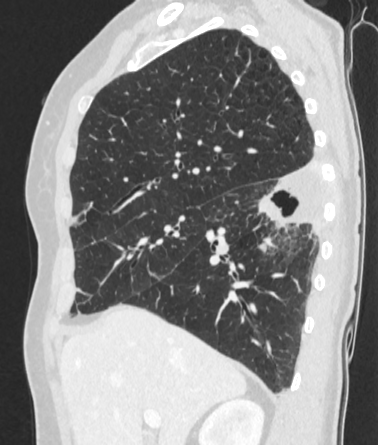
Chest CT, sagittal reformatted image, lung window (level -500, width 1500 HU).
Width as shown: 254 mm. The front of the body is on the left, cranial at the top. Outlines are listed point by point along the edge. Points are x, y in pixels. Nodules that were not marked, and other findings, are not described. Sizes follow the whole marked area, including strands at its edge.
On this image: This plane shows an irregularly shaped cavitating mass of about 56 by 48 mm in the mid zone, posterior. There is cavitation within it. Its outline runs through 312,158 301,168 278,177 271,190 257,200 257,211 268,216 274,228 306,225 314,234 313,240 317,240 318,229 324,226 320,213 327,186.
IMPRESSION: 56 mm cavitating mass in the mid zone.